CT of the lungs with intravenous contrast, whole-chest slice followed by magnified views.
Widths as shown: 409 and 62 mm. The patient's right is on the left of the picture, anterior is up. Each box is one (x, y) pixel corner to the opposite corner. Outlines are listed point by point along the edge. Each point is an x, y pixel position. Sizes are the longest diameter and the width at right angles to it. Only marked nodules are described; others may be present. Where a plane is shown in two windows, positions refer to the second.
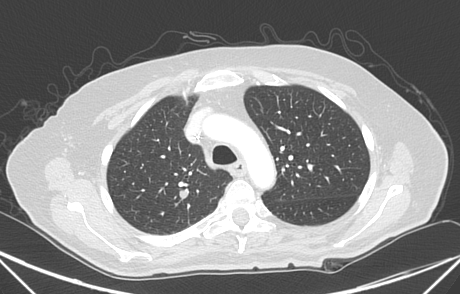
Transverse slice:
Round solid nodule in the right upper lung, away from the chest wall, about 0.8 x 0.8 cm. Position: (180, 191) to (188, 198).
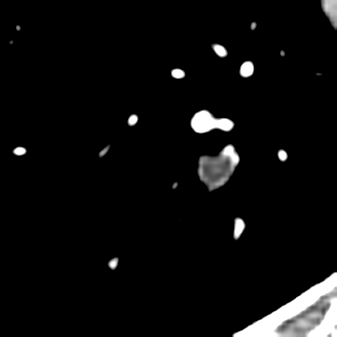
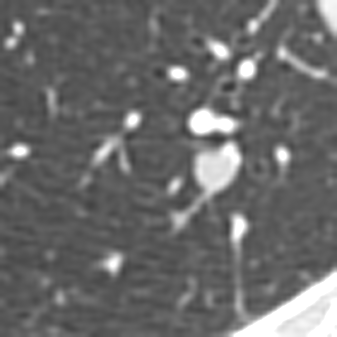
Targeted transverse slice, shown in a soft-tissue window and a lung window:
A rounded solid nodule is seen in the right upper lung, away from the chest wall; it measures about 0.8 x 0.8 cm on this slice. Its outline runs through 199,159 197,177 207,190 220,192 234,185 240,168 229,155 205,154.
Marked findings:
Solid nodule in the right upper lung, up to 0.8 cm on these images.